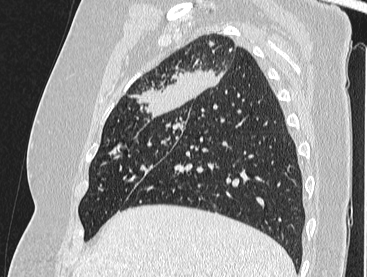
CT of the chest with intravenous contrast, sagittal reconstruction, lung window settings.
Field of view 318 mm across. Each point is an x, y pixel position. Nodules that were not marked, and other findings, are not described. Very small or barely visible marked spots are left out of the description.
{"findings": "At least two nodules are seen on this plane. (1) 0.6 x 0.5 cm nodule in the apical zone, at (211, 43). (2) 0.4 x 0.3 cm nodule in the mid lung, posteriorly, at (239, 111).", "impression": "Multiple pulmonary nodules, up to 0.6 cm here."}